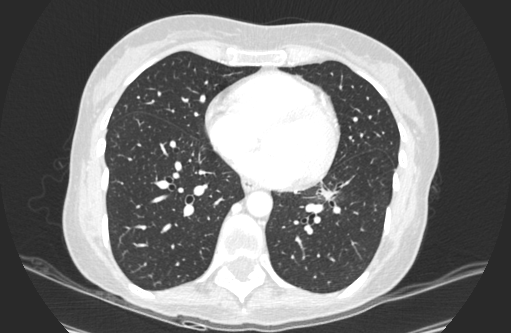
CT of the lungs, contrast-enhanced, axial image through the lower lungs, lung window.
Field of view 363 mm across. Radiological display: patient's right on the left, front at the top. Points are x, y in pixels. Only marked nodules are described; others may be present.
This slice shows a solid nodule of about 1.1 x 0.9 cm in the lower zone of the left lung. Location on the image: (328, 195).